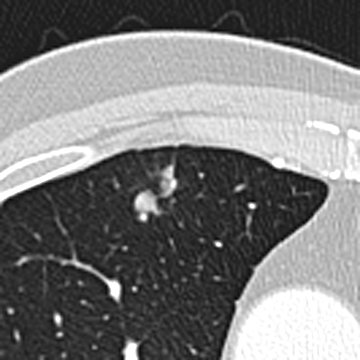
Thoracic CT, five magnified axial slices from top to bottom, lung window (level -450, width 1500 HU).
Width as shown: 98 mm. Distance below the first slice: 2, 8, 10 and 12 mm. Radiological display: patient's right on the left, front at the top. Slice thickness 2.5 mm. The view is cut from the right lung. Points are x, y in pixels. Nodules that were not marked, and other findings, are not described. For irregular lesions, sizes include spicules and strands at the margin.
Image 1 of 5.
A solid lung nodule is seen in the right lung; it measures about 15 by 7 mm on this slice.
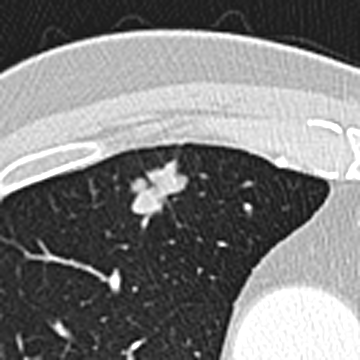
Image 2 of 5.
It measures about 19 by 12 mm on this slice.
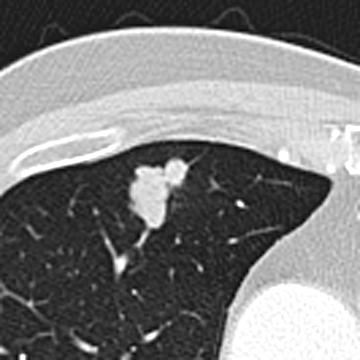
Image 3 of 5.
It measures about 21 by 15 mm on this slice. It is of uniform soft-tissue density and hides the vessels within it.
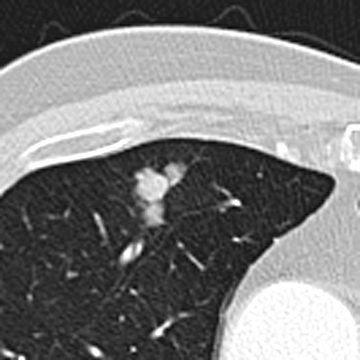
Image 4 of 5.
It measures about 20 by 14 mm on this slice.
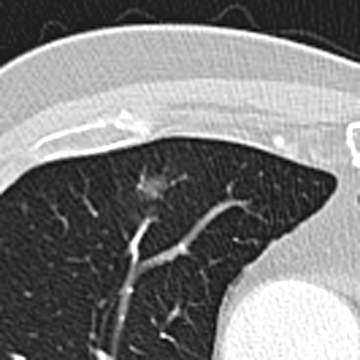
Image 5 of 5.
About 7 mm here. Location on the image: (153, 189).
Summary: Solid lung nodule in the right lung, up to 21 mm on these images.